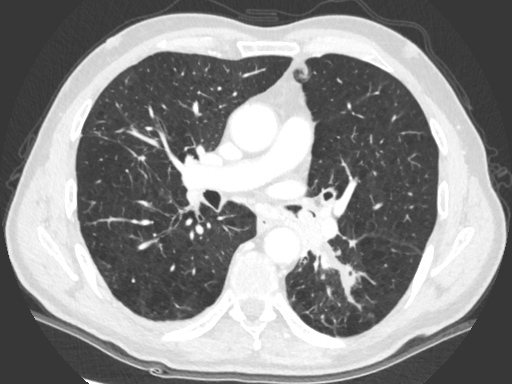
CT of the chest, an overview slice, then enlarged views.
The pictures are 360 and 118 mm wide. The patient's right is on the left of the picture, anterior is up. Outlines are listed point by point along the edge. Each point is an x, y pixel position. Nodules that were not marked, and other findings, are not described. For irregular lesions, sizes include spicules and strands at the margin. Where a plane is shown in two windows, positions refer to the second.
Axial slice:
This slice shows an irregular mass or group of merging nodules of about 41 by 14 mm in the left mid lung, posteriorly. Its edge follows 326,242 322,245 321,248 325,252 329,265 339,270 348,296 348,290 354,282 354,276 351,277 348,276 346,267 343,267 336,261.
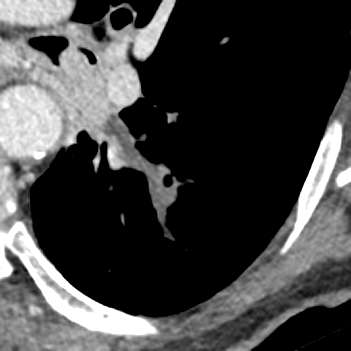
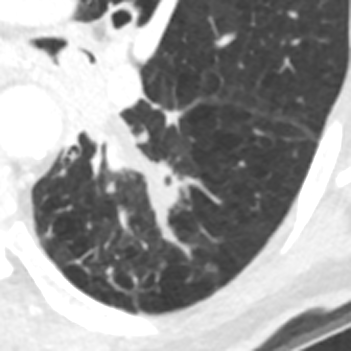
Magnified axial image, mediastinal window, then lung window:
An irregular mass or group of merging nodules is seen in the left mid lung; it measures about 41 by 14 mm on this slice. It is of uniform soft-tissue density and hides the vessels within it. On the soft-tissue window it remains visible, about 20 HU. Its outline runs through 116,116 107,128 115,137 123,163 144,174 164,227 164,216 177,198 177,188 164,186 160,168 139,155.
IMPRESSION: Solid lesion in the left mid lung, up to 41 mm on these images.